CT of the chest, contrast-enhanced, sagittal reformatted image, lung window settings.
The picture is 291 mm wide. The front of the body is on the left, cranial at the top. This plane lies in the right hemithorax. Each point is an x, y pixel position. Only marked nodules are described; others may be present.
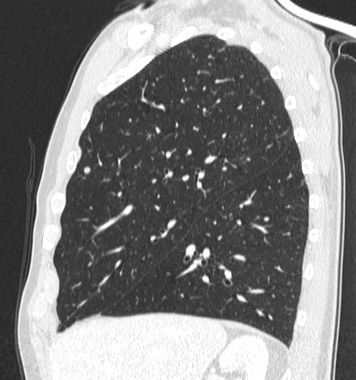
FINDINGS: There is a pulmonary nodule in the right mid zone, anterior, measuring about 7 mm. Location on the image: (87, 169).
Impression: Right mid zone: pulmonary nodule, 7 mm in average diameter.